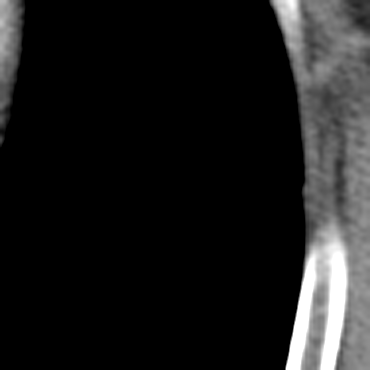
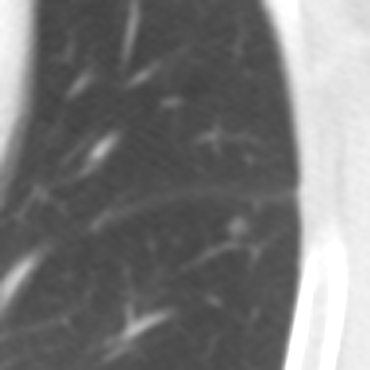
Chest CT, targeted transverse slice, shown in a soft-tissue window and a lung window.
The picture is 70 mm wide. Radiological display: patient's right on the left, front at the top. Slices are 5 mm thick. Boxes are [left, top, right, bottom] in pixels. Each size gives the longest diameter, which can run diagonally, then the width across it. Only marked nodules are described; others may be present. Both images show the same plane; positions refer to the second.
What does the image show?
A nodule is seen in the lung, close to the pleura; it measures about 0.4 x 0.4 cm on this slice.
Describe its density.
Distance to the pleura is about 9 mm.
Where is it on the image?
Position: [228, 217, 251, 239].